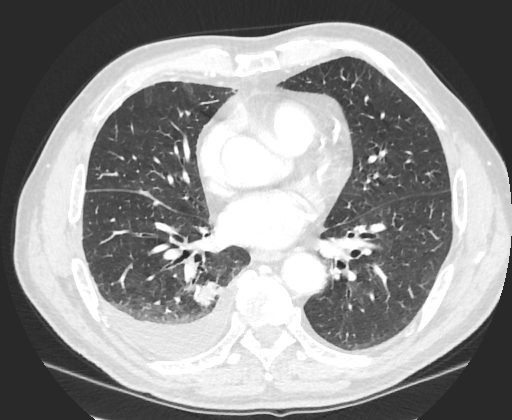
Thoracic CT with intravenous contrast, axial slice, lung window (level -550, width 1400 HU).
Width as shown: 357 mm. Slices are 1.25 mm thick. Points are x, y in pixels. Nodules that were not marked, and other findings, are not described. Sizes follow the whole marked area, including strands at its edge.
- Findings: Solid nodule in the right lower zone, posterior, about 19 x 14 mm.
- Position: (207, 294).